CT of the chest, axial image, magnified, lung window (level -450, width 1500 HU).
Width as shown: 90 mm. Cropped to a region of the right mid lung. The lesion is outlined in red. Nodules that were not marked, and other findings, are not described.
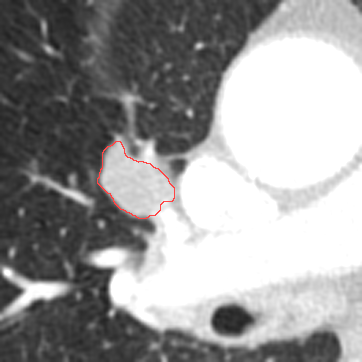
Findings: There is a solid lung nodule in the mid zone of the right lung, abutting the mediastinal or hilar structures, measuring about 20 x 13 mm. It is dense throughout, with no ground-glass part.